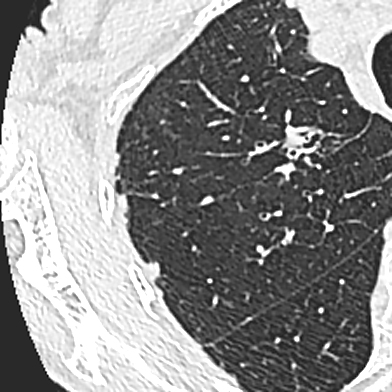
CT of the lungs, series of seven magnified axial images, cranial to caudal, lung window.
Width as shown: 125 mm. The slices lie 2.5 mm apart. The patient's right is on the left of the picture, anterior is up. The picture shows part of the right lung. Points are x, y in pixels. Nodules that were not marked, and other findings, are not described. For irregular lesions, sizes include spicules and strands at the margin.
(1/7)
This slice shows three pulmonary nodules. (1) Solid lesion, 0.7 x 0.3 cm, in the right lung, at (122, 201). (2) 0.5 x 0.4 cm solid lesion in the right lung, at (154, 268). (3) Solid pulmonary nodule, 0.6 x 0.4 cm, in the right lung, at (294, 139).
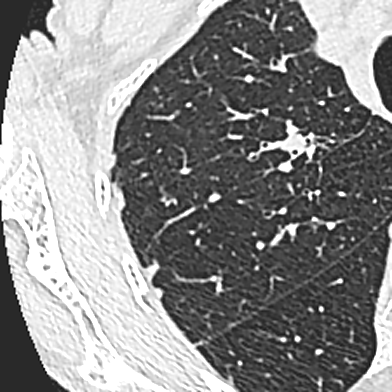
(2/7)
There are four pulmonary nodules on this slice. (1) 0.8 x 0.4 cm solid lesion in the right lung, at (118, 195). (2) Solid lesion, 0.5 x 0.4 cm, in the right lung, at (151, 270). (3) 0.4 x 0.2 cm solid lesion in the right lung, at (158, 290). (4) Solid pulmonary nodule, 0.7 x 0.6 cm, in the right lung, away from the chest wall, at (297, 143).
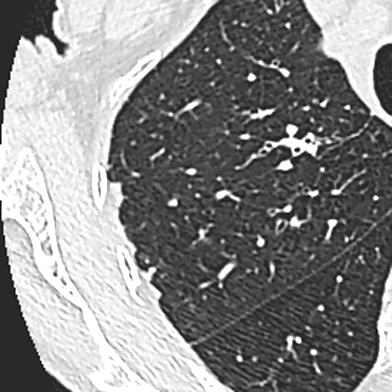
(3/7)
This slice shows at least two nodules. (1) 0.7 x 0.3 cm solid lesion in the right lung, at (115, 188). (2) Cluster of touching nodules or irregular nodule, 1.0 x 0.4 cm, in the right lung, at (150, 276).
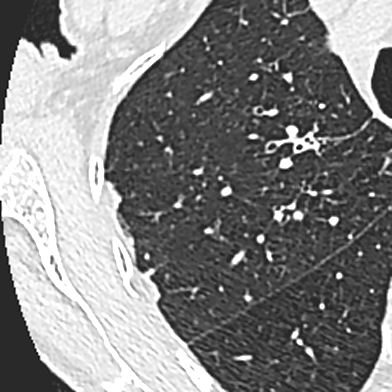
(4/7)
This slice shows at least three nodules. (1) 1.3 x 0.4 cm cluster of touching nodules or irregular nodule in the right lung, in contact with the chest wall pleura, at (115, 200). (2) Solid lesion, 0.7 x 0.3 cm, in the right lung, against the costal pleura, at (129, 239). (3) Irregular nodule or cluster of touching nodules, 1.2 x 0.6 cm, in the right lung, against the costal pleura, at (147, 275).
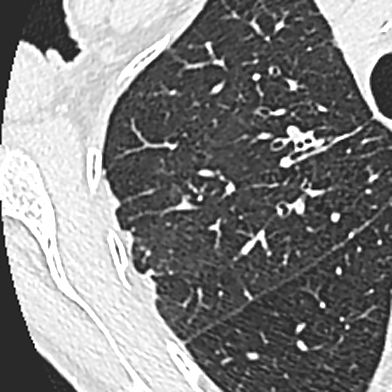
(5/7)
At least three nodules are seen on this slice. (1) 1.1 x 0.3 cm cluster of touching nodules or irregular nodule in the right lung, abutting the pleura, at (116, 203). (2) 1.6 x 0.4 cm band-like opacity in the right lung, against the costal pleura, at (128, 236). (3) 1.2 x 0.4 cm solid lesion in the right lung, in contact with the chest wall pleura, at (149, 285).
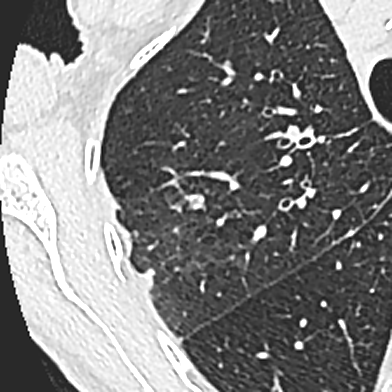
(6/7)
At least three nodules are seen on this slice. (1) 0.5 x 0.2 cm solid lesion in the right lung, at (116, 208). (2) Irregular nodule or cluster of touching nodules, 1.2 x 0.3 cm, in the right lung, at (125, 235). (3) Solid lesion, 0.8 x 0.4 cm, in the right lung, at (149, 274).
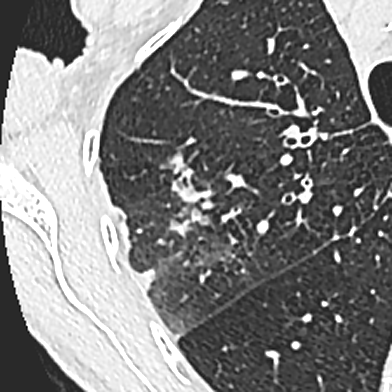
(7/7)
At least three nodules are seen on this slice. (1) Elongated, band-like lesion, 1.6 x 0.4 cm, in the right lung, abutting the pleura, at (121, 214). (2) Solid lesion, 0.9 x 0.6 cm, in the right lung, against the costal pleura, at (145, 279). (3) Irregular nodule or cluster of touching nodules, 2.7 x 1.5 cm, in the right lung, at (184, 190).
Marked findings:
These slices show multiple nodules in the right lung.